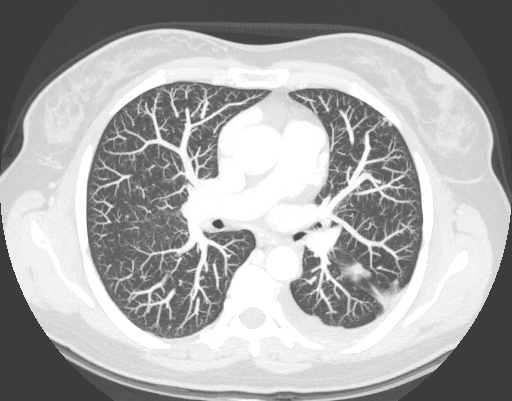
CT of the chest, contrast-enhanced, axial maximum intensity projection, 12 mm slab, lung window settings.
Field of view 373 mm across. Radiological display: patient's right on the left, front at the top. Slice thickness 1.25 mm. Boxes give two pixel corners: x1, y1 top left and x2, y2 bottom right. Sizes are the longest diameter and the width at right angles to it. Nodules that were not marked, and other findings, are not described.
Findings: At least three nodules are seen on this projection. (1) Solid pulmonary nodule, 12 x 11 mm, in the left mid zone, posterior, within x1=350 y1=263 x2=366 y2=277. (2) Cluster of touching nodules or irregular nodule, 10 x 9 mm, in the left mid lung, anteriorly, within x1=381 y1=116 x2=393 y2=126. (3) Pulmonary nodule, 6 mm, in the left mid lung, posteriorly, within x1=392 y1=278 x2=399 y2=286.
Summary: Multiple pulmonary nodules in the left lung, up to 12 mm here.